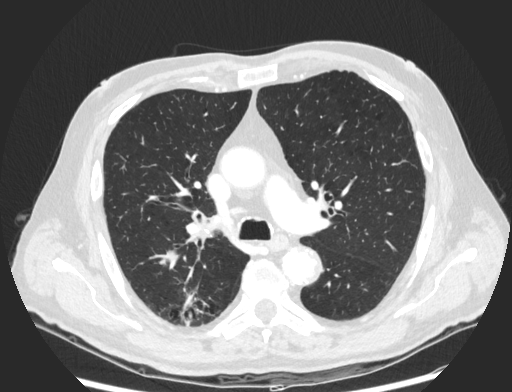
Chest CT, contrast-enhanced, axial image, lung window.
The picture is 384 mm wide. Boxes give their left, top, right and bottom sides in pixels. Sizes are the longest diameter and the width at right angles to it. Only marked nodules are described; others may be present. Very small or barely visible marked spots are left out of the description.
Findings: There is a solid nodule in the right lung, measuring about 1.6 x 0.8 cm. It is larger on the slices below. Its bounding box is left=159, top=250, right=177, bottom=265.